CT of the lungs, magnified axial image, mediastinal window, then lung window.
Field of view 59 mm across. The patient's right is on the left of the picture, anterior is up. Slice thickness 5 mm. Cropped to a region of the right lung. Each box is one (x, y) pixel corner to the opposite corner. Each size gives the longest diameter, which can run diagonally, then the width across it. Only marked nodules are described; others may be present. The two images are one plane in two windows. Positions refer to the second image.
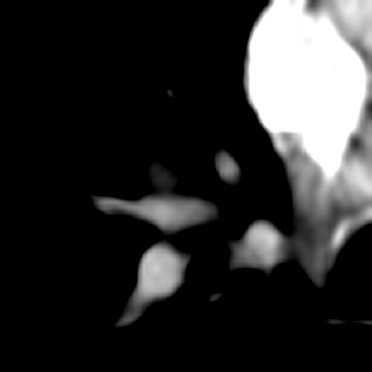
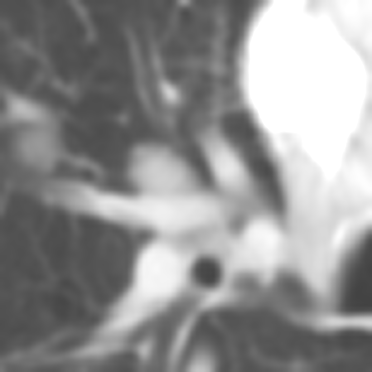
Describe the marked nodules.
Two nodules are seen on this slice. (1) Nodule, 8 mm, in the right lung, within (15, 130) to (62, 173). (2) Nodule, 12 x 8 mm, in the right lung, within (130, 145) to (202, 197).